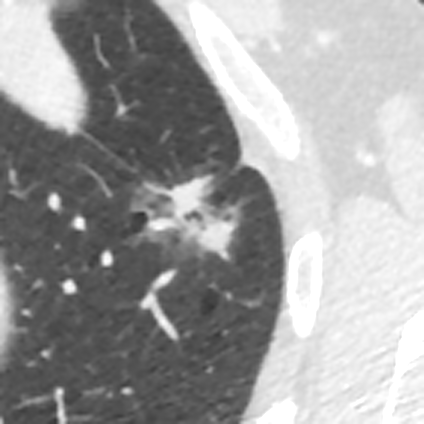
CT of the chest, magnified axial image, lung window (level -600, width 1500 HU).
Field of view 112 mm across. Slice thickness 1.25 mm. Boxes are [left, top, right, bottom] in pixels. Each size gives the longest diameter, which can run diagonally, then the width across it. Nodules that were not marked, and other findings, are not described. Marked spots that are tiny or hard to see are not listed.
- Findings: Solid nodule in the lung, peripheral, about 12 x 9 mm in its largest part. It is cut in two separate parts on this slice.
- Position: Its bounding box is [170, 179, 207, 217].